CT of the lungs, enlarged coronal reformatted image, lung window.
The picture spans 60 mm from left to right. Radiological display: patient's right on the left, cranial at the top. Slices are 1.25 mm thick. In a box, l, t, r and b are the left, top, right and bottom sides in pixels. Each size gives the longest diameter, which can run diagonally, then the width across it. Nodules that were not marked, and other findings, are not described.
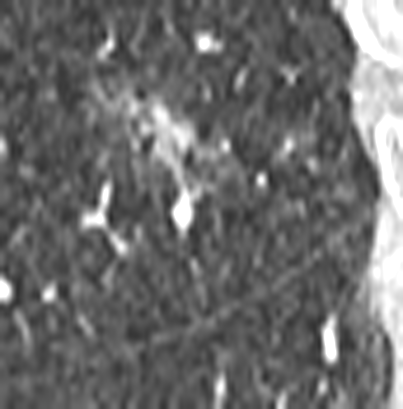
On this image: A subsolid nodule is seen in the lung; it measures about 11 by 8 mm on this plane. Location on the image: l=144, t=109, r=208, b=166.